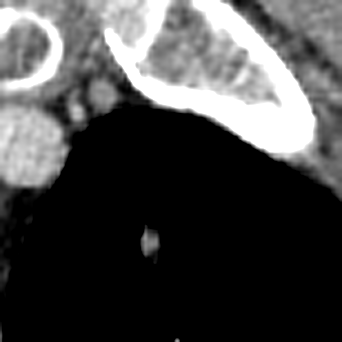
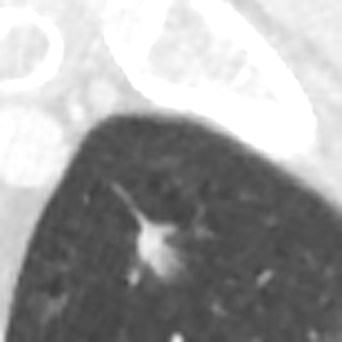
CT of the lungs, enlarged transverse slice, shown in a soft-tissue window and a lung window.
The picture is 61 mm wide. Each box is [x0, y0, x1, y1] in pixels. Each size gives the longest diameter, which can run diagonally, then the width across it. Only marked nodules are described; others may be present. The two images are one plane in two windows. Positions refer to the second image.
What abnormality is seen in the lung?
There is a solid nodule in the lung, surrounded by aerated lung, measuring about 9 x 5 mm.
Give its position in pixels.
Its bounding box is [142, 227, 172, 274].